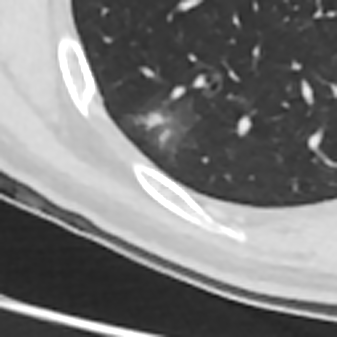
CT of the lungs, enlarged transverse slice, lung window settings.
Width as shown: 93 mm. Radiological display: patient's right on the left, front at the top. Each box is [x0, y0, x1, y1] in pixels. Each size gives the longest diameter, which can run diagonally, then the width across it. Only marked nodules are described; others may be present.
{"findings": "There are two pulmonary nodules on this slice. (1) Solid nodule, 6 mm, within [146, 112, 165, 132]. (2) 5 by 3 mm solid nodule, within [159, 130, 171, 144]."}